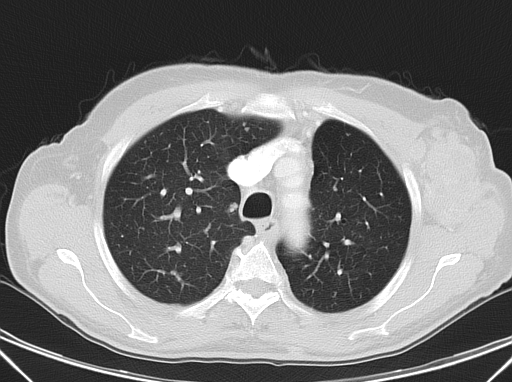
CT of the chest, contrast-enhanced, axial slice, lung window (level -450, width 1500 HU).
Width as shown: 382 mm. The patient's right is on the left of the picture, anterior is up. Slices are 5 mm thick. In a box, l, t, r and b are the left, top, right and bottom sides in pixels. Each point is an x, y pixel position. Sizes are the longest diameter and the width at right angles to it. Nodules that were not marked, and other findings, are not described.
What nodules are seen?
Two nodules are seen on this slice. (1) Nodule, 8 x 6 mm, in the right lung, within l=230, t=202, r=238, b=211. (2) Nodule, 4 mm, in the upper zone of the left lung, anteriorly, close to the pleura, at (348, 134).